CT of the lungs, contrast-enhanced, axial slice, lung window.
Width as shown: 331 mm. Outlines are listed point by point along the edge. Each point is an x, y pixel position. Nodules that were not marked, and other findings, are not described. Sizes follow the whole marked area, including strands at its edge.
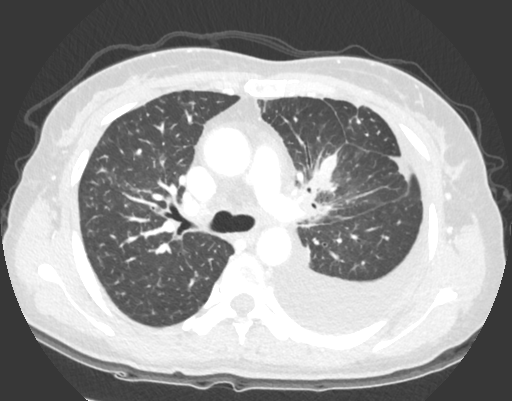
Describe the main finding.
Solid lung mass in the left lung, about 2.8 x 1.7 cm.
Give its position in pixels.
Its edge follows 335,152 324,159 321,167 319,169 316,169 314,176 310,182 310,184 316,187 319,191 332,191 336,188 330,181 332,172 337,164.